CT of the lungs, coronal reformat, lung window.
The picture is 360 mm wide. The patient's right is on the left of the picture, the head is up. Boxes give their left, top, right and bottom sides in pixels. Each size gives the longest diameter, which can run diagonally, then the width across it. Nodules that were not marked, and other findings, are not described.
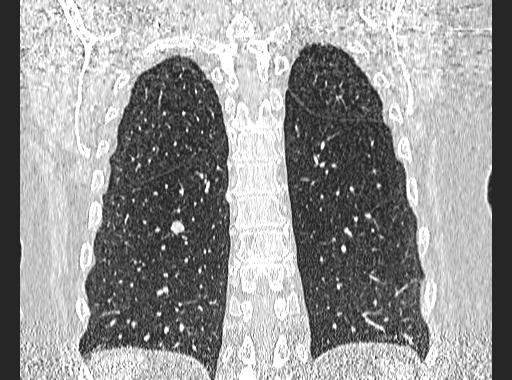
Round solid pulmonary nodule in the right lung, about 1.0 x 0.9 cm. It is dense throughout, with no ground-glass part. Location on the image: left=172, top=222, right=184, bottom=233.